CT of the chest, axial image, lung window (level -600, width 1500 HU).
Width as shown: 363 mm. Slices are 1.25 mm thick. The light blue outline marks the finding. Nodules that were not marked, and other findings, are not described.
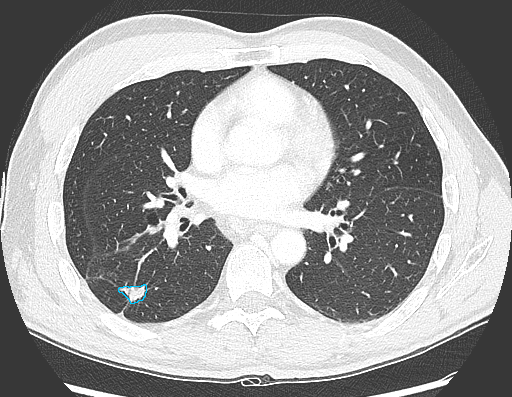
This slice shows an irregular solid pulmonary nodule of about 1.9 x 1.2 cm in the right mid lung, posteriorly.